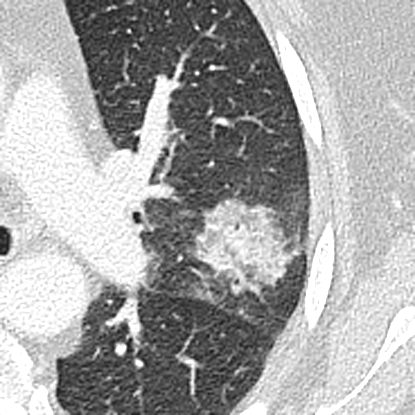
CT of the lungs, targeted axial slice, lung window settings.
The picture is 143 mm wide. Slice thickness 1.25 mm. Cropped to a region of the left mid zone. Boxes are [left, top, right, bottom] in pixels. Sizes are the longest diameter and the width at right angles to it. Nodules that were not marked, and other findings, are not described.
There is a solid lung mass in the mid zone of the left lung, subpleural, measuring about 37 by 35 mm. Its bounding box is [194, 198, 301, 299].